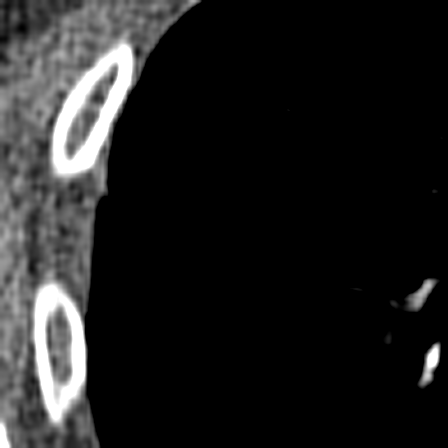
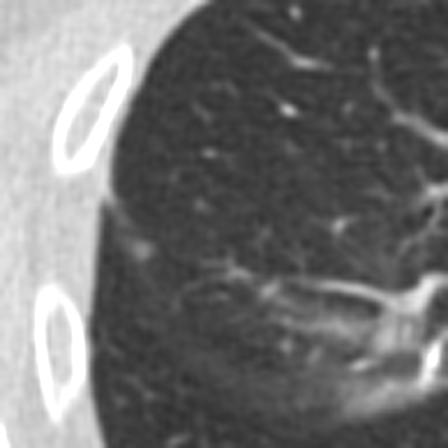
Chest CT, magnified axial slice, shown in a soft-tissue window and a lung window.
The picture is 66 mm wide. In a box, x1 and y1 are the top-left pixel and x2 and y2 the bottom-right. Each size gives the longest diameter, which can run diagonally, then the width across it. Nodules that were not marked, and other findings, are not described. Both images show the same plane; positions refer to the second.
There are two pulmonary nodules on this slice. (1) Nodule, 4 mm, close to the pleura, within x1=129 y1=240 x2=156 y2=261. (2) 9 by 7 mm solid nodule, within x1=374 y1=314 x2=424 y2=359.